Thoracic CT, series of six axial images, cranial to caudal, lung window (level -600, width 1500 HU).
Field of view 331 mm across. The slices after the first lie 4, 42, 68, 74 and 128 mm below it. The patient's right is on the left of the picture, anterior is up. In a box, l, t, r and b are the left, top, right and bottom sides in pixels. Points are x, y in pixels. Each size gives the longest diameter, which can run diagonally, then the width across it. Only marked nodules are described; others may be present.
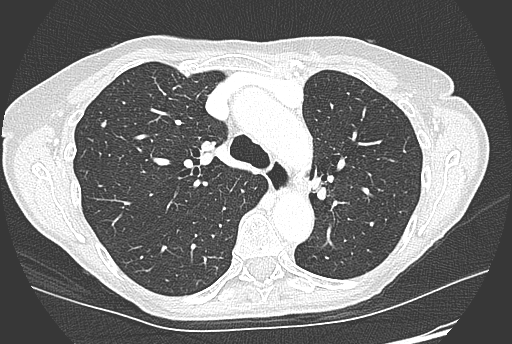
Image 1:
Lung nodule in the upper zone of the right lung, anterior, about 0.5 x 0.4 cm. It lies at (104, 123).
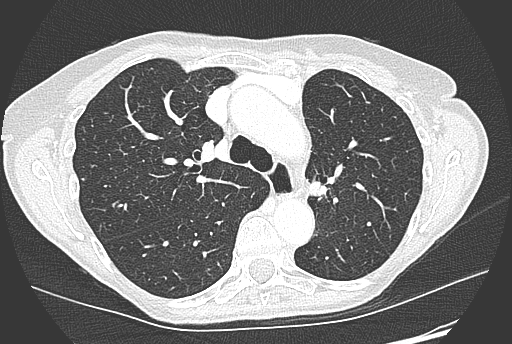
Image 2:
There is a lung nodule in the upper zone of the right lung, against the costal pleura, measuring about 0.3 x 0.3 cm. It lies at (82, 179).
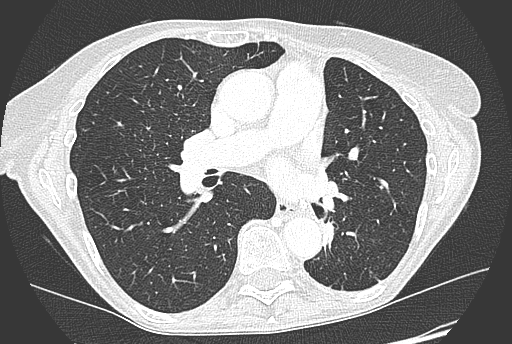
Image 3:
There is a lung nodule in the left mid zone, surrounded by aerated lung, measuring about 0.4 x 0.3 cm. It lies at (380, 187).
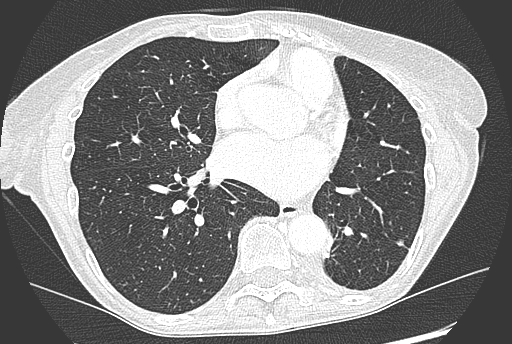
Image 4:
There is a lung nodule in the left lung, posterior, measuring about 0.5 x 0.4 cm. Location on the image: l=396, t=240, r=403, b=245.
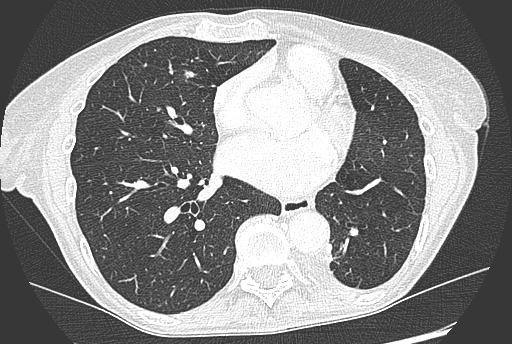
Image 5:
A solid lung nodule is seen in the right lung, anteriorly; it measures about 0.6 x 0.5 cm on this slice. It lies within l=186, t=72, r=195, b=79.
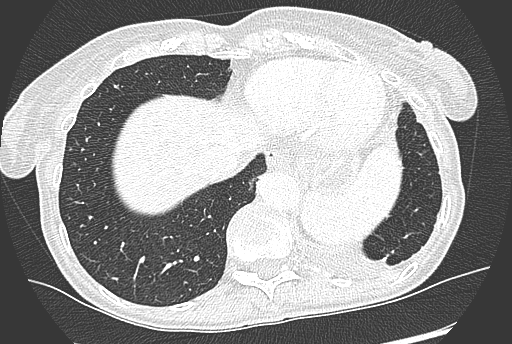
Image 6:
Lung nodule in the right basal zone, subpleural, about 0.4 x 0.2 cm. It lies about 2 mm from the chest wall pleura. Position: (71, 148).
Conclusion: These slices show multiple nodules in both lungs.